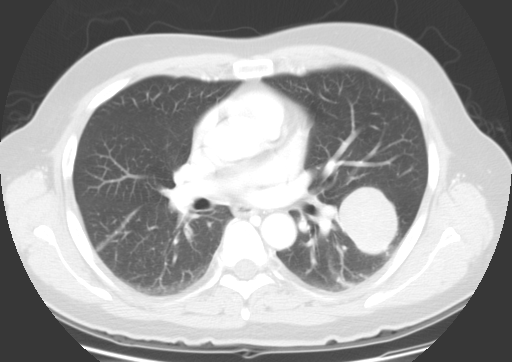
Thoracic CT with intravenous contrast, axial slice, lung window settings.
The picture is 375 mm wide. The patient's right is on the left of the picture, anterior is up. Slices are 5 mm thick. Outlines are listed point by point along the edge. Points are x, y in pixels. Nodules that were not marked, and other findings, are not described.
A solid mass is seen in the left mid lung; it measures about 53 x 42 mm on this slice. Its edge follows (357, 186) (346, 192) (342, 197) (338, 210) (339, 219) (343, 230) (359, 250) (367, 254) (379, 255) (386, 250) (398, 231) (395, 206) (382, 190) (373, 189) (368, 186).